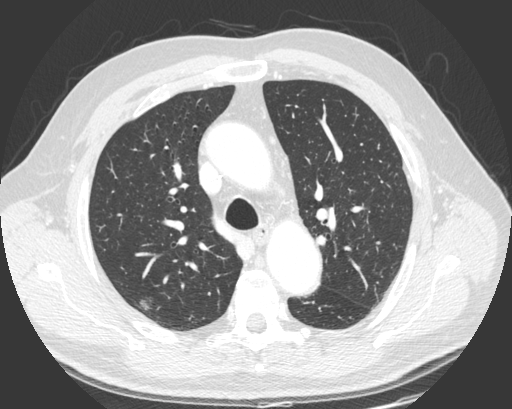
CT of the chest, series of six axial images, cranial to caudal, lung window (level -600, width 1500 HU).
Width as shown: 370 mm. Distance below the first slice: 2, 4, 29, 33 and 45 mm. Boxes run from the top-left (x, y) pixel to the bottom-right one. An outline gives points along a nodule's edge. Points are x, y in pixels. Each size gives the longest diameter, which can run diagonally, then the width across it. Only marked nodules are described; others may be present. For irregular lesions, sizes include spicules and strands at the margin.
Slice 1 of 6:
Subsolid pulmonary nodule in the right lung, posteriorly, about 0.8 x 0.6 cm. It is larger on the slices below. Position: (139, 300) to (149, 310).
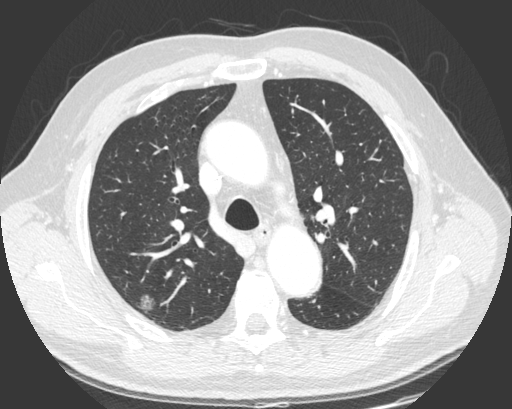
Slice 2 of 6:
A subsolid pulmonary nodule is seen in the right lung, posteriorly, peripheral; it measures about 1.2 x 1.0 cm on this slice. Its bounding box is (141, 296) to (154, 312).
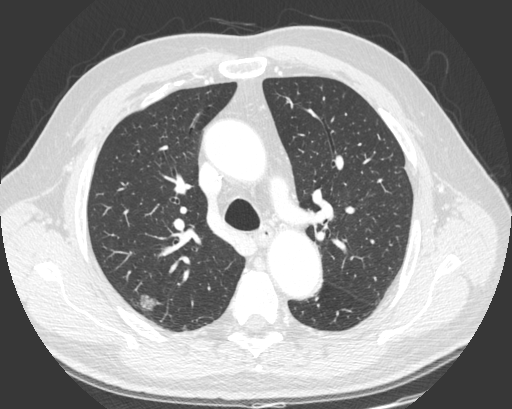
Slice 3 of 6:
There is a subsolid pulmonary nodule in the right lung, posteriorly, close to the pleura, measuring about 1.3 x 1.0 cm. It lies about 4 mm from the chest wall pleura. Outline: 141,296 141,305 144,308 152,310 152,308 156,306 156,303 149,296 146,295.
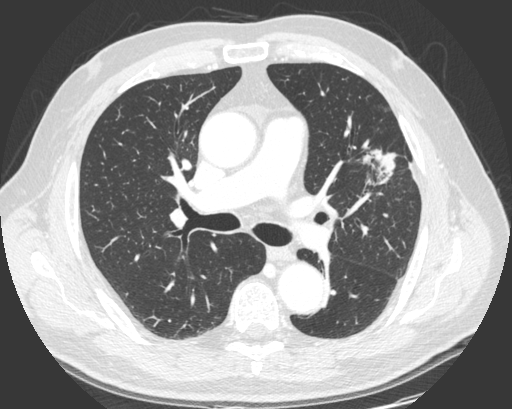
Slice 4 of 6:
Solid mass in the left lung, about 2.8 x 2.5 cm. Its bounding box is (362, 150) to (396, 185).
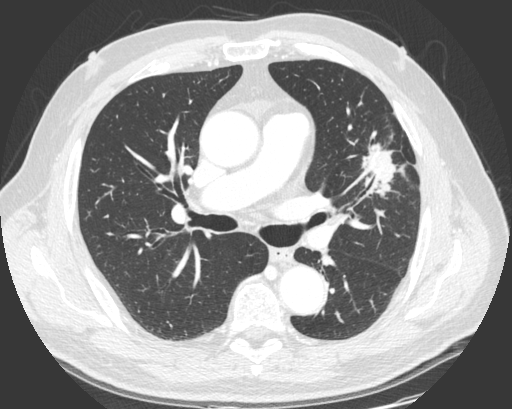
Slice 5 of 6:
A lobulated or irregular solid mass is seen in the left lung; it measures about 3.6 x 2.3 cm on this slice. It is dense throughout, with no ground-glass part. Its outline runs through 377,145 363,158 363,167 371,170 376,178 369,193 383,194 389,190 387,183 395,167 391,163 391,150 381,150.
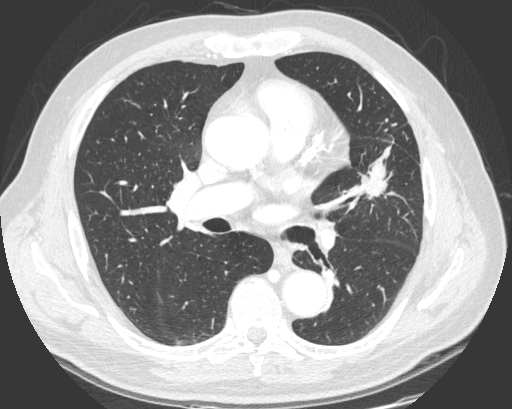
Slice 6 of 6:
There is a solid mass in the left lung, measuring about 4.8 x 1.9 cm. Its edge follows 390,147 368,172 370,178 363,176 362,184 350,189 347,197 365,190 370,198 385,187 385,181 381,180 384,175 381,160.
Summary: These slices show two lesions, one in each lung.